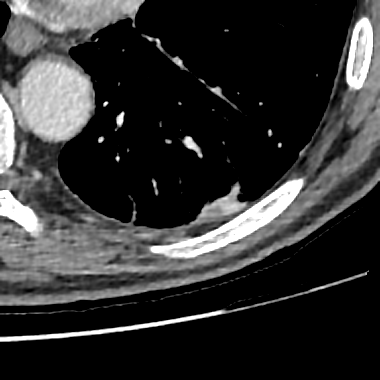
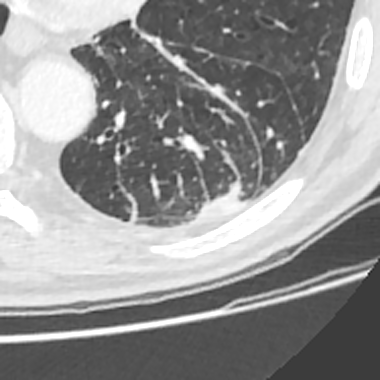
Thoracic CT, magnified axial slice, mediastinal window, then lung window.
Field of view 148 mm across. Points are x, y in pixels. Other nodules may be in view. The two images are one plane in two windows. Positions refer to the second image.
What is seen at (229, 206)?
Solid lesion in the lung, in contact with the chest wall pleura, about 24 by 11 mm. It is of uniform soft-tissue density and hides the vessels within it. It is of soft-tissue attenuation, about 100 HU.